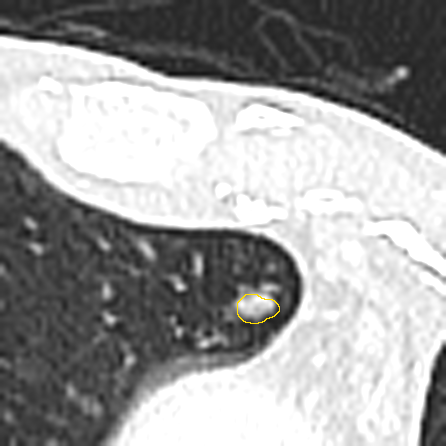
Chest CT, enlarged transverse slice, lung window.
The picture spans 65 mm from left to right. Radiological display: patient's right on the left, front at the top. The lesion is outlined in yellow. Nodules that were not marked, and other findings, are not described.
This slice shows a solid pulmonary nodule of about 6 by 4 mm.